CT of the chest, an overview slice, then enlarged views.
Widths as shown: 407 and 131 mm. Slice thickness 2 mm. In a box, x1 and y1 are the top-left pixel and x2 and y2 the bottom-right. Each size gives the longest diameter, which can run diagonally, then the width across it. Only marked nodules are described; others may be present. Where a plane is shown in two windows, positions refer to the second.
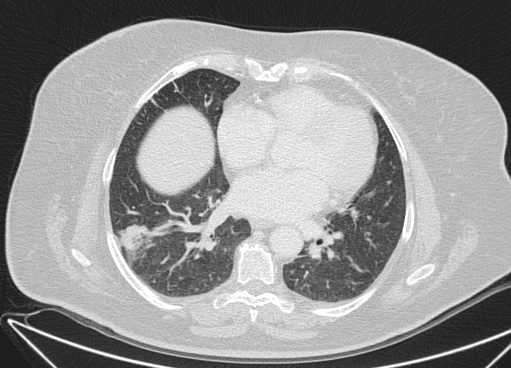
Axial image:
Mass in the right lung, posterior, about 33 x 30 mm. Location on the image: x1=118 y1=224 x2=153 y2=262.
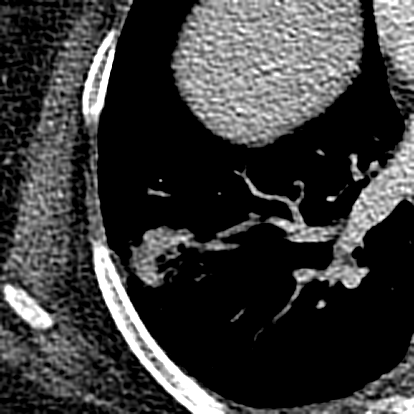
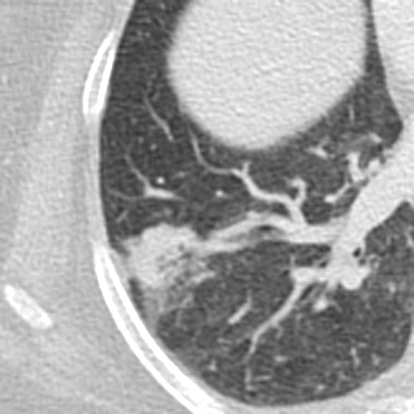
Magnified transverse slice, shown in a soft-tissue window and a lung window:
A mass is seen in the right lung; it measures about 33 x 30 mm on this slice. Its bounding box is x1=122 y1=222 x2=211 y2=319.
Impression: Mass in the right lung, up to 33 mm on these images.